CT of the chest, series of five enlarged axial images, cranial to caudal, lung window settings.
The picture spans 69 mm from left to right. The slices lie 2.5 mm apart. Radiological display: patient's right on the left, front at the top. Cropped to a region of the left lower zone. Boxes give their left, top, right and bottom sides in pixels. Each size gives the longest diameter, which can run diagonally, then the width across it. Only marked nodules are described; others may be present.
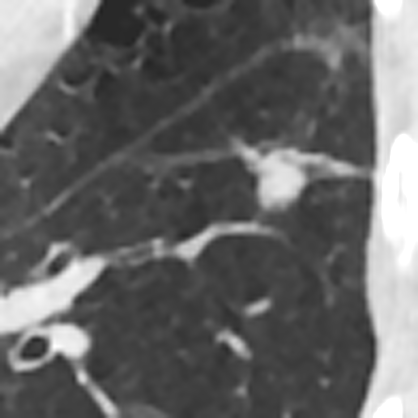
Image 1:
This slice shows a solid lung nodule of about 10 x 9 mm in the left lower lung. It lies within left=260, top=158, right=309, bottom=212.
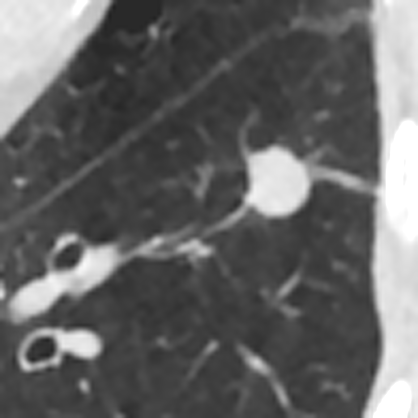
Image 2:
About 12 x 11 mm here. It is of uniform soft-tissue density and hides the vessels within it. Location on the image: left=245, top=149, right=310, bottom=221.
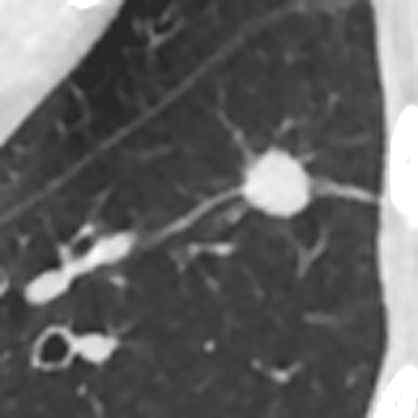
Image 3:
At this level it is about 12 x 11 mm. It lies within left=243, top=145, right=310, bottom=212.
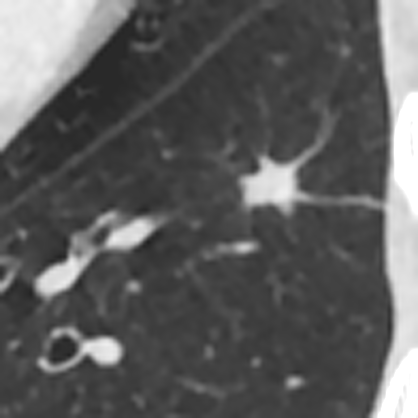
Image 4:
At this level it is about 12 x 9 mm. Position: left=243, top=154, right=302, bottom=219.
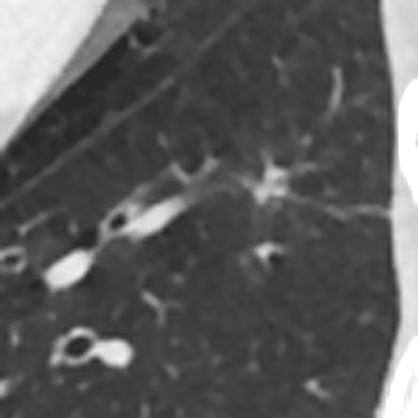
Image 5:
The lung nodule measures about 8 x 5 mm here. This slice passes near its lower edge. Position: left=256, top=166, right=287, bottom=208.
Impression: Solid lung nodule in the lower zone of the left lung, up to 12 mm on these images.